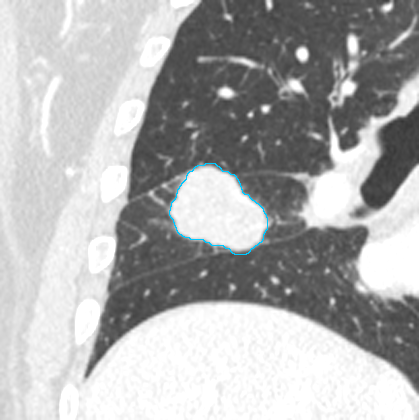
Thoracic CT, enlarged coronal reconstruction, lung window.
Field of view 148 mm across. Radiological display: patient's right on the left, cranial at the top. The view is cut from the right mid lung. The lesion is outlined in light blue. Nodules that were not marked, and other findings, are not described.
FINDINGS: A solid lung mass is seen in the right mid zone; it measures about 34 by 29 mm on this plane. It is dense throughout, with no ground-glass part.
Conclusion: Right mid zone: solid lung mass, 34 mm.